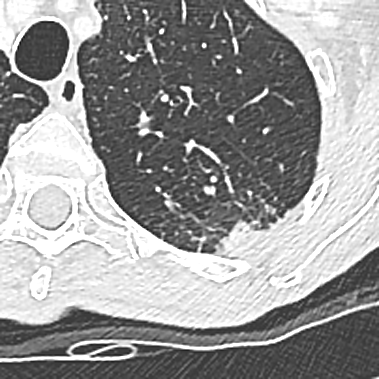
Thoracic CT, series of seven enlarged axial images, cranial to caudal, lung window settings.
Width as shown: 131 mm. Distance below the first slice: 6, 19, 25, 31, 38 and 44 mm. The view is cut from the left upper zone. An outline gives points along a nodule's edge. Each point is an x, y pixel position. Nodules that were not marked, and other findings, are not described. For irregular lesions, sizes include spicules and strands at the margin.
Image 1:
There is a solid mass in the left upper zone, measuring about 21 by 10 mm. It is larger on the slices below. Its outline runs through (267, 229) (262, 227) (260, 220) (240, 221) (214, 246) (213, 254) (239, 254) (258, 241).
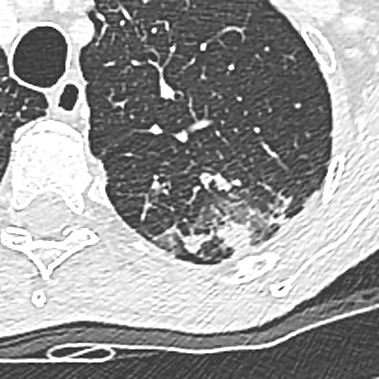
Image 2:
About 51 by 20 mm here. Its outline runs through (292, 198) (281, 191) (263, 212) (245, 203) (218, 201) (190, 223) (186, 234) (173, 227) (152, 242) (173, 256) (195, 254) (204, 260) (225, 260) (256, 248) (288, 222).
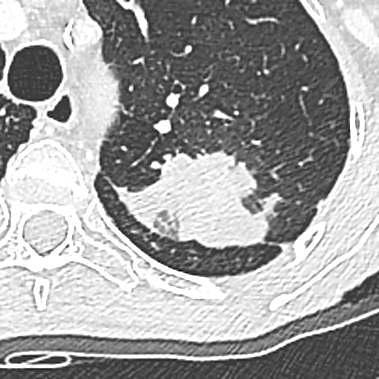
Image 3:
About 60 by 34 mm here. Its edge follows (282, 201) (273, 193) (258, 199) (254, 212) (247, 199) (256, 181) (223, 150) (194, 158) (164, 154) (150, 164) (159, 177) (132, 191) (109, 181) (143, 228) (214, 249) (261, 245).
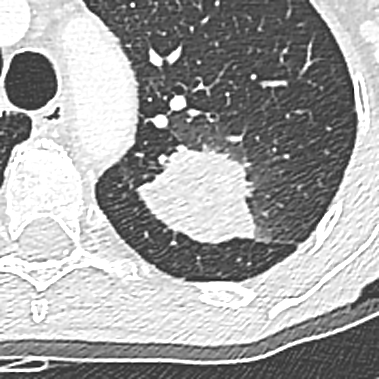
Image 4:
About 45 by 33 mm here. Outline: (135, 188) (153, 217) (202, 245) (256, 238) (258, 226) (247, 203) (256, 186) (245, 179) (250, 164) (206, 145) (199, 150) (178, 146) (152, 181).
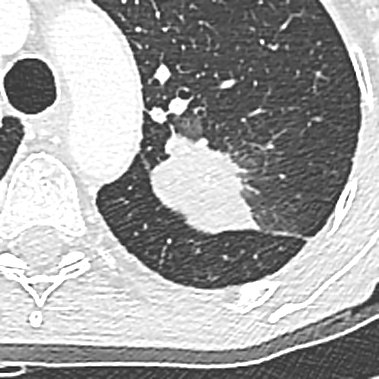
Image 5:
At this level it is about 45 by 29 mm. Its edge follows (173, 130) (165, 145) (171, 155) (153, 170) (154, 192) (169, 207) (188, 213) (187, 222) (204, 231) (257, 228) (234, 175) (246, 171) (227, 154) (209, 150) (205, 139) (193, 144).
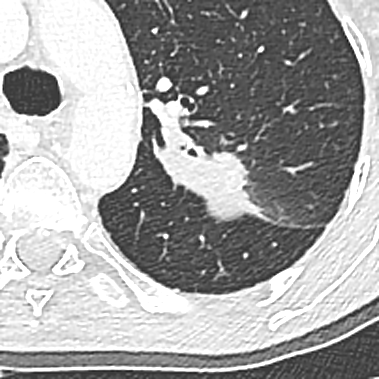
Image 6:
The mass measures about 43 by 23 mm here. It is larger on the slices above. Outline: (154, 150) (171, 177) (173, 188) (185, 189) (201, 198) (214, 220) (228, 222) (246, 213) (257, 215) (263, 211) (251, 204) (244, 191) (249, 175) (235, 156) (193, 156) (173, 144).
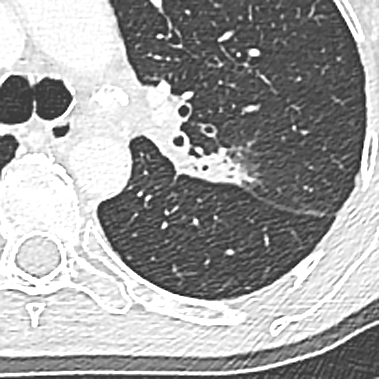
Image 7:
At this level it is about 27 by 13 mm. It is larger on the slices above. Outline: (255, 180) (249, 175) (247, 168) (236, 164) (226, 154) (228, 150) (223, 148) (216, 153) (197, 158) (186, 169) (178, 172) (215, 185) (231, 183) (239, 187) (244, 181) (252, 183).
Summary: Solid mass in the left upper zone, up to 60 mm on these images.